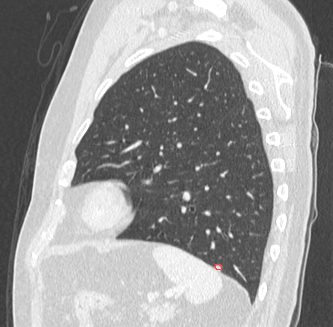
Thoracic CT, sagittal reconstruction, lung window (level -600, width 1600 HU).
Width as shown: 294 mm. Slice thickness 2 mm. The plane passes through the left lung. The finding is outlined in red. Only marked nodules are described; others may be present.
On this image: Nodule in the left lower lobe, posterior, about 0.5 x 0.4 cm.